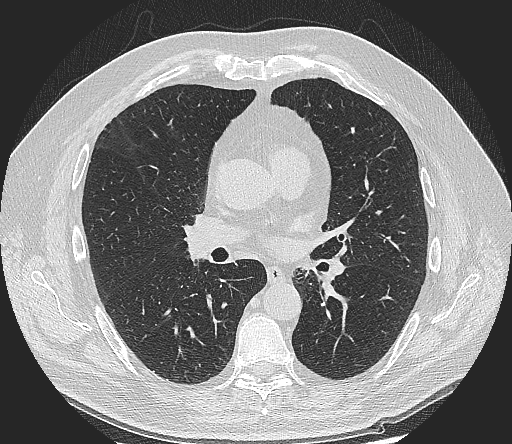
CT of the chest, five axial slices from top to bottom, lung window (level -500, width 1500 HU).
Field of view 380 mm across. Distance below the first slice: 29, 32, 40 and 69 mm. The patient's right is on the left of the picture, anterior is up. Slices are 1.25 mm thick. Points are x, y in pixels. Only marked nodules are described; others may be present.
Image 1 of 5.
No nodule is recorded at this level.
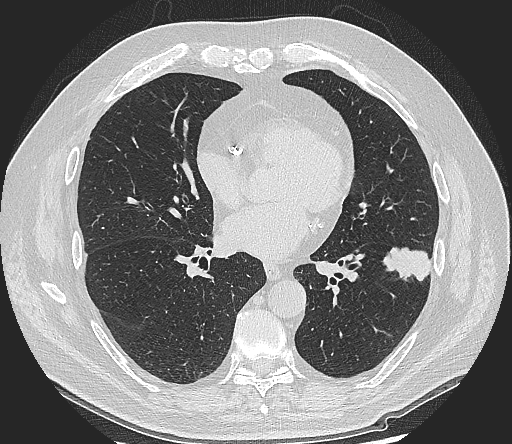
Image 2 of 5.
Solid mass in the left lung, about 35 x 23 mm. It is dense throughout, with no ground-glass part. Location on the image: (405, 262).
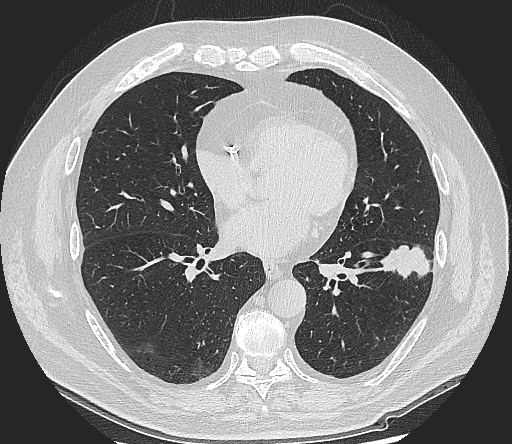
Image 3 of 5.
About 38 x 26 mm here. It is largest on this slice. It lies at (405, 262).
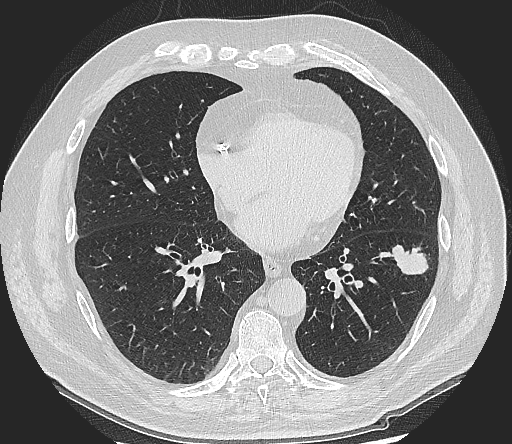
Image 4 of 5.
About 29 x 20 mm here. It lies at (413, 263).
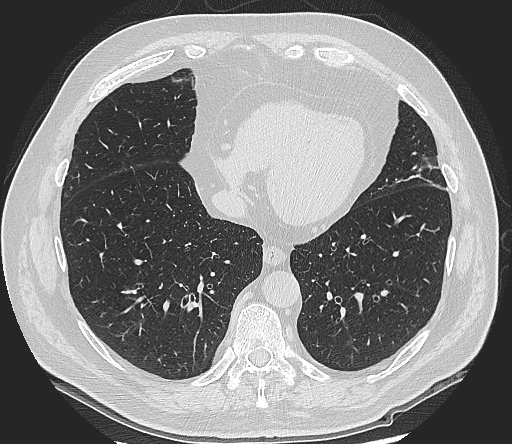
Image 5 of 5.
No nodule is marked on this slice.
IMPRESSION: Solid mass in the left lung. It is 38 x 26 mm at its widest and spans 25 mm craniocaudally.